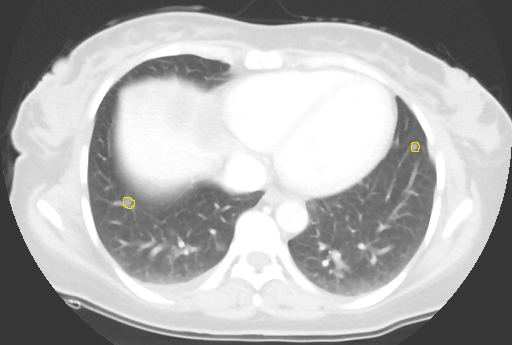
Chest CT, transverse slice, lung window (level -600, width 1500 HU).
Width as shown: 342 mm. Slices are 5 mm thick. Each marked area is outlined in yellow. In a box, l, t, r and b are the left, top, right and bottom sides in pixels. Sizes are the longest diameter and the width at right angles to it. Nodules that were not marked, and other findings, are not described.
Findings: This slice shows two pulmonary nodules. (1) Nodule, 7 mm, in the right basal zone, within l=124, t=198, r=133, b=207. (2) 6 mm nodule in the left basal lung, anterior, subpleural, within l=412, t=143, r=418, b=150.
IMPRESSION: Multiple pulmonary nodules in both lungs, up to 7 mm here.